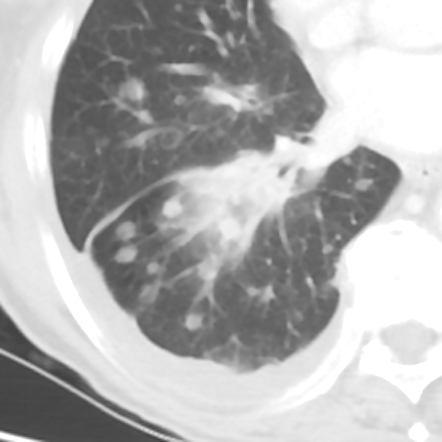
Thoracic CT, three magnified axial slices from top to bottom, lung window settings.
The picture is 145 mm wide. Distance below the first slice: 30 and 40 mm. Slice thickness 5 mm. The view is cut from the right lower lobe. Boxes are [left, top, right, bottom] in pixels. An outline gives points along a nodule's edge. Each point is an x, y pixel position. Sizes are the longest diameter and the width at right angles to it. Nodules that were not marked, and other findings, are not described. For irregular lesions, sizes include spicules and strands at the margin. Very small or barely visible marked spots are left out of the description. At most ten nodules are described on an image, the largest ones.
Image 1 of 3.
At least 12 lesions are seen on this slice. (1) 10 by 8 mm nodule in the right lung, away from the chest wall, within [119, 79, 148, 102]. (2) 6 by 4 mm nodule in the right lung, surrounded by aerated lung, within [135, 134, 146, 151]. (3) Nodule, 6 by 4 mm, in the right lung, away from the chest wall, within [135, 111, 152, 126]. (4) Nodule, 9 by 5 mm, in the right lung, within [141, 280, 157, 306]. (5) 4 mm nodule in the right lung, within [149, 262, 158, 272]. (6) 4 mm nodule in the right lung, surrounded by aerated lung, within [175, 95, 187, 106]. (7) 8 by 6 mm nodule in the right lung, close to the pleura, within [183, 313, 205, 330]. (8) 49 by 36 mm group of merging nodules or irregular mass in the right lower lobe, within [161, 153, 296, 276]. (9) 4 mm nodule in the right lung, within [325, 244, 332, 254]. (10) Nodule, 5 mm, in the right lung, within [359, 180, 371, 191].
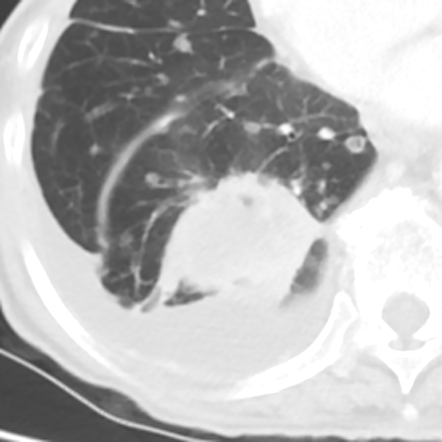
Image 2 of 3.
This slice shows nine pulmonary lesions. (1) Nodule, 3 mm, in the right lung, away from the chest wall, at (96, 149). (2) 6 by 3 mm nodule in the right lung, within [123, 230, 132, 247]. (3) Nodule, 4 mm, in the right lung, surrounded by aerated lung, within [143, 87, 155, 96]. (4) Nodule, 5 mm, in the right lung, surrounded by aerated lung, within [143, 174, 160, 187]. (5) Nodule, 5 mm, in the right lung, surrounded by aerated lung, within [157, 71, 169, 86]. (6) 7 by 5 mm nodule in the right lung, surrounded by aerated lung, within [174, 36, 191, 52]. (7) Solid mass, 67 by 49 mm, in the right lower lobe, against the costal pleura, within [155, 172, 339, 298]. (8) Nodule, 5 mm, in the right lung, away from the chest wall, within [245, 121, 261, 134]. (9) 6 mm nodule in the right lung, within [347, 139, 366, 154].
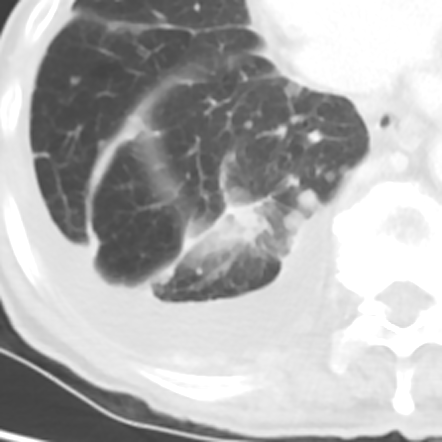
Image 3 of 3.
This slice shows at least four lesions. (1) Nodule, 4 mm, in the right lung, close to the pleura, within [67, 77, 80, 86]. (2) 4 mm nodule in the right lung, away from the chest wall, within [194, 2, 201, 13]. (3) 42 by 26 mm group of merging nodules or irregular mass in the right lower lobe, outline 233,151 226,153 218,171 223,210 210,226 191,222 184,233 180,259 195,273 214,255 246,245 271,225 268,200 229,185 229,165 237,163. (4) Nodule, 5 mm, in the right lung, away from the chest wall, within [305, 131, 322, 145].
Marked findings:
These slices show multiple lesions in the right lung.